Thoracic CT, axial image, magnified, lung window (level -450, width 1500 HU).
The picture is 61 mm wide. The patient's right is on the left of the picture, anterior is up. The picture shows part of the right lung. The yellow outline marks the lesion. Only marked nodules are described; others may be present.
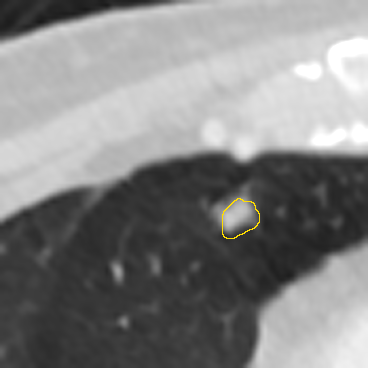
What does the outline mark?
A solid nodule is seen in the right lung; it measures about 7 x 5 mm on this slice.